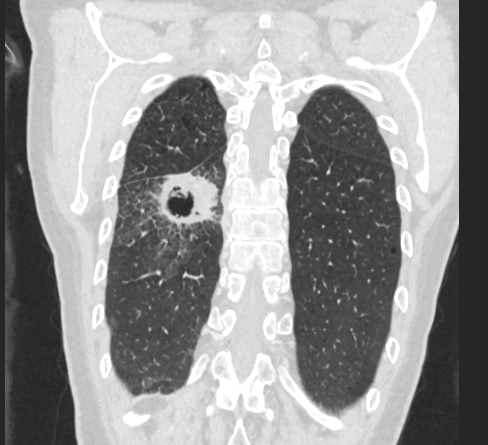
Chest CT, contrast-enhanced, coronal reconstruction, lung window.
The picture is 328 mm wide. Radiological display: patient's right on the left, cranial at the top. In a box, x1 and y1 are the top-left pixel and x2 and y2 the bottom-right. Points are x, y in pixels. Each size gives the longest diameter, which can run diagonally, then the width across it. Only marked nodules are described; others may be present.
This plane shows two pulmonary lesions. (1) 0.4 x 0.3 cm solid nodule in the right lung, at (143, 233). (2) Cavitating lung mass, 5.1 x 4.4 cm, in the right mid lung, within x1=151 y1=173 x2=225 y2=228.